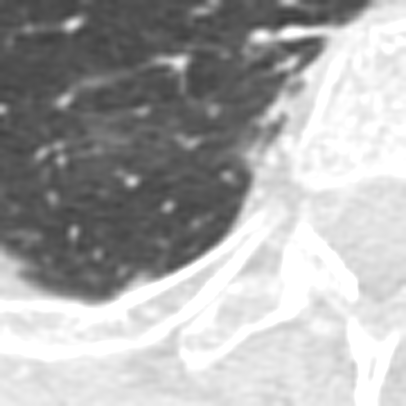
Thoracic CT, four magnified axial slices from top to bottom, lung window (level -600, width 1600 HU).
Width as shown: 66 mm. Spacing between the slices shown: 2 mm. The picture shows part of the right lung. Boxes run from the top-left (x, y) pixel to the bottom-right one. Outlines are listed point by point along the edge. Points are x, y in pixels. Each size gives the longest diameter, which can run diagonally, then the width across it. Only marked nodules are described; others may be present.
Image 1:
A solid nodule is seen in the right lung; it measures about 0.4 x 0.2 cm on this slice. It is larger on the slices below. It lies within (128, 271) to (152, 287).
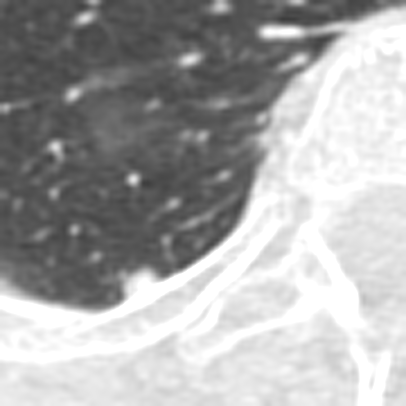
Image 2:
Oval solid nodule in the right lung, in contact with the chest wall pleura, about 0.7 x 0.4 cm. Location on the image: (122, 266) to (161, 295).
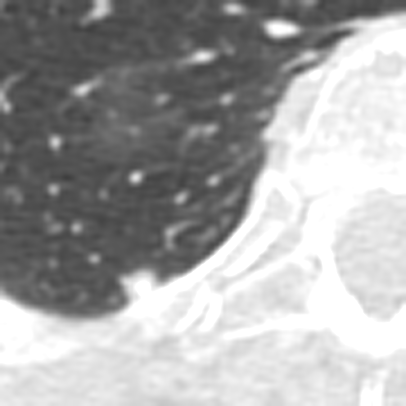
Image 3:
Solid nodule in the right lung, against the costal pleura, about 0.6 x 0.4 cm. It lies within (122, 271) to (160, 296).
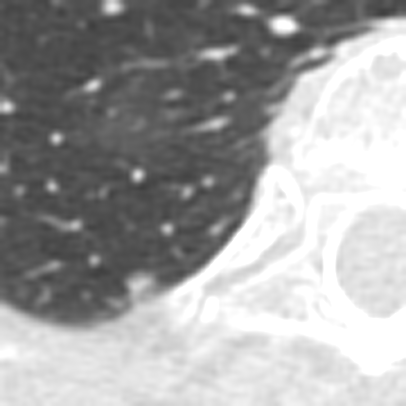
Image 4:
There is a solid nodule in the right lung, against the costal pleura, measuring about 0.6 x 0.5 cm. Its outline runs through 144,266 131,273 131,294 137,300 157,285 156,272.
Conclusion: Solid nodule in the right lung, up to 0.7 cm on these images.